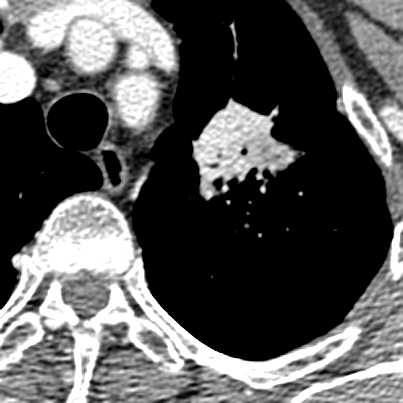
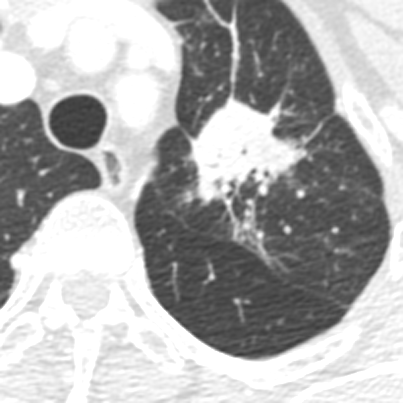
CT of the chest, one mass in several planes.
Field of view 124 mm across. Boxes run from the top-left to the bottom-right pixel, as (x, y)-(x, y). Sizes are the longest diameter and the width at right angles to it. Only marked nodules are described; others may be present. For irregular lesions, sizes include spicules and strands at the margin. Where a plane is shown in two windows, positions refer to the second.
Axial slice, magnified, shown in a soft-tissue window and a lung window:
There is a lobulated or irregular solid mass in the lung, measuring about 3.6 x 2.9 cm. It is of uniform soft-tissue density and hides the vessels within it. Its bounding box is (193, 99)-(298, 199).
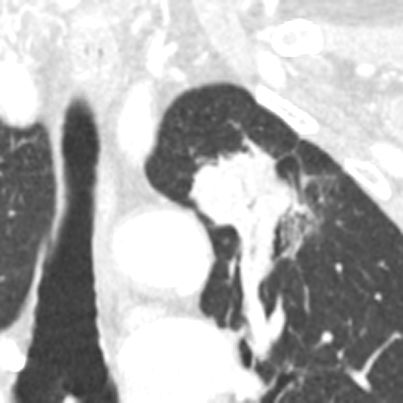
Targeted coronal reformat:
At this level it is about 3.5 x 2.8 cm. Position: (192, 144)-(303, 236).
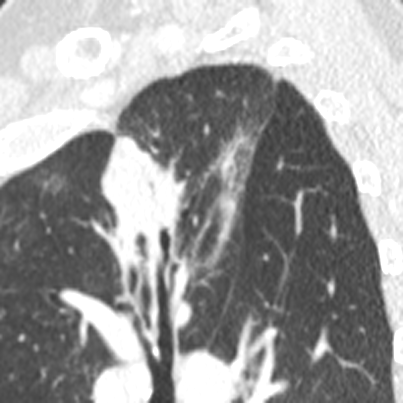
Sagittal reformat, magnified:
It measures about 3.4 x 2.4 cm on this plane. Its bounding box is (103, 137)-(181, 236).
Conclusion: Solid mass in the lung. It measures 3.6 x 2.9 cm on its widest slice and 31 mm from top to bottom, volume about 10 mL.